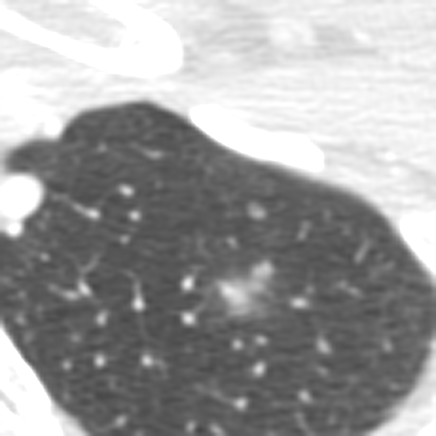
CT of the lungs, eight magnified axial slices from top to bottom, lung window.
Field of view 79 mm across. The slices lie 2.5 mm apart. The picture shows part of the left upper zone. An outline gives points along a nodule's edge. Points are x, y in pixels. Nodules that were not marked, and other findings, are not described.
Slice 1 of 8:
This slice shows a solid nodule of about 1.1 x 0.6 cm in the left upper zone. It is larger on the slices below. Outline: 276,268 262,265 252,280 225,281 220,289 228,305 239,310 250,296 264,294.
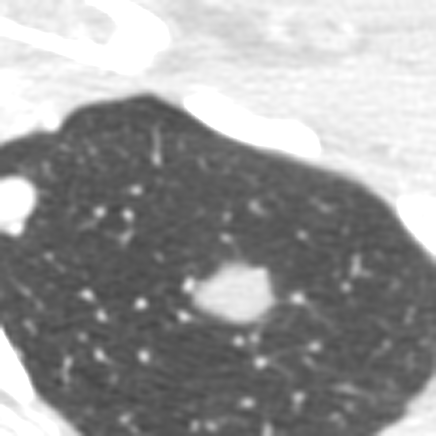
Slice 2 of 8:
This slice shows a solid nodule of about 1.6 x 1.2 cm in the left upper lung. Outline: 194,285 190,293 194,309 238,329 250,329 276,311 272,271 264,265 233,262.
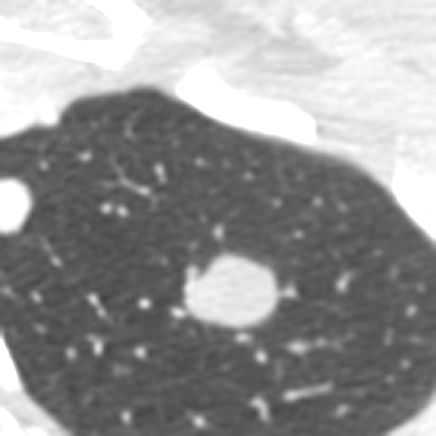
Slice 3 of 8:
There is a solid nodule in the upper zone of the left lung, away from the chest wall, measuring about 1.8 x 1.5 cm. It is dense throughout, with no ground-glass part. Outline: 182,294 191,317 243,333 268,328 280,309 275,274 244,258 214,258.
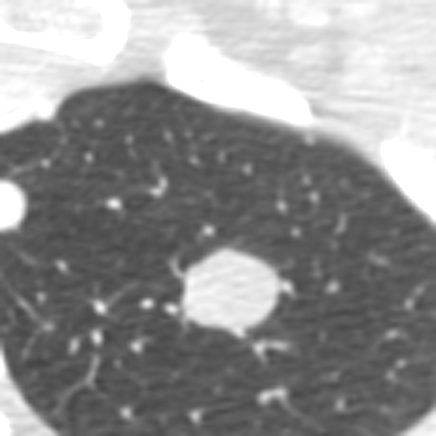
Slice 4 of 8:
There is a solid nodule in the left upper zone, surrounded by aerated lung, measuring about 1.9 x 1.7 cm. Its edge follows 223,250 190,267 182,312 195,325 247,340 268,323 279,305 279,270 251,254.
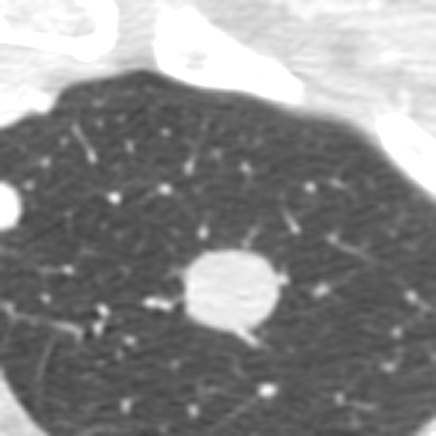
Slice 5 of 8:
This slice shows a round solid nodule of about 1.8 x 1.6 cm in the left upper lung, away from the chest wall. Its outline runs through 193,263 186,275 186,312 205,328 244,336 271,317 280,281 270,262 230,250.
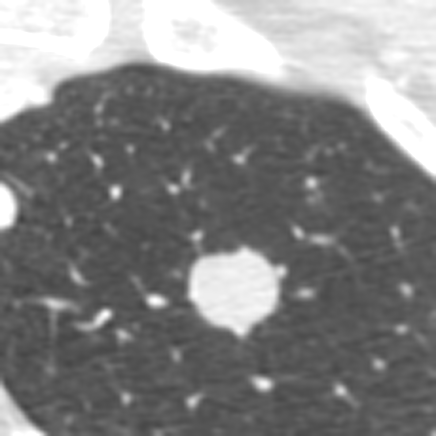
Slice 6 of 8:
Solid nodule in the upper zone of the left lung, surrounded by aerated lung, about 1.7 x 1.7 cm. Its outline runs through 245,246 232,254 201,259 190,278 190,305 202,321 236,336 248,336 268,324 280,305 280,285 268,259.
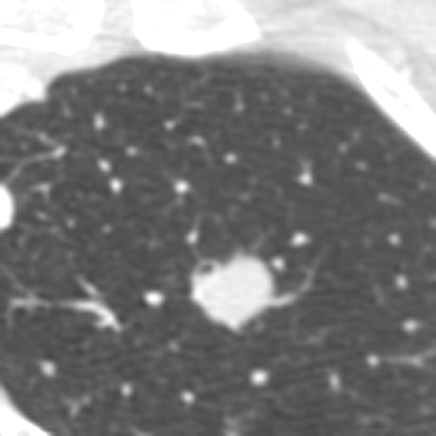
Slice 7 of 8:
Round solid nodule in the left upper zone, surrounded by aerated lung, about 1.6 x 1.5 cm. Its outline runs through 242,250 225,269 199,273 193,284 193,299 214,325 239,335 268,313 280,294 268,263.
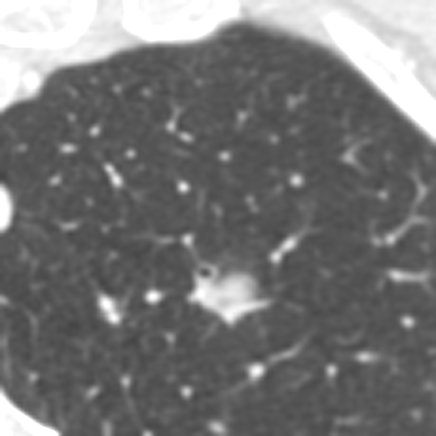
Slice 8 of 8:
There is a solid nodule in the upper zone of the left lung, measuring about 1.1 x 0.7 cm. It is larger on the slices above. Its edge follows 260,282 237,273 213,285 201,300 214,313 223,314 249,305 260,294.
IMPRESSION: Solid nodule in the left upper lung. It has a volume of about 3 mL and a craniocaudal extent of 19 mm.